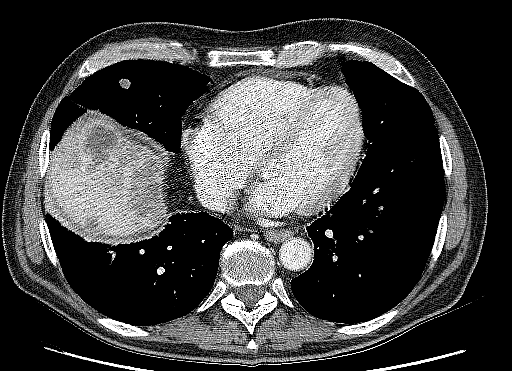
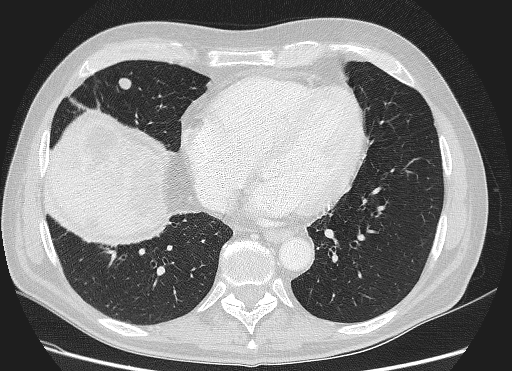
Chest CT, transverse slice through the lower lungs, shown in a soft-tissue window and a lung window.
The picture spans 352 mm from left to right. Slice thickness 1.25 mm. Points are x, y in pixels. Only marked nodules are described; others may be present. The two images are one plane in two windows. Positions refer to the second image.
A solid pulmonary nodule is seen in the lower zone of the right lung, anterior, subpleural; it measures about 10 x 9 mm on this slice. Distance to the pleura is about 10 mm. Position: (125, 84).